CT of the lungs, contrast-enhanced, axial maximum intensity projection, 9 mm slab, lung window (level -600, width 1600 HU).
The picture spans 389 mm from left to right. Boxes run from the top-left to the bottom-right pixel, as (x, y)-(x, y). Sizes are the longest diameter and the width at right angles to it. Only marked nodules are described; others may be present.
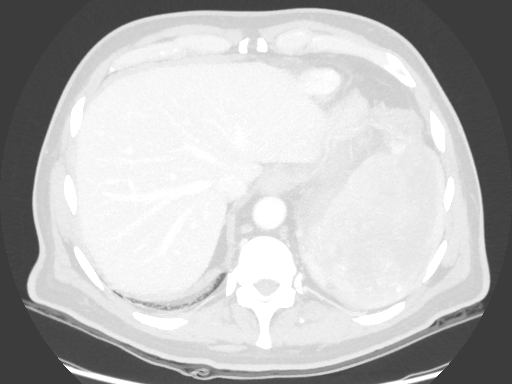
Solid mass in the left lung, about 149 by 106 mm. Position: (300, 122)-(445, 309).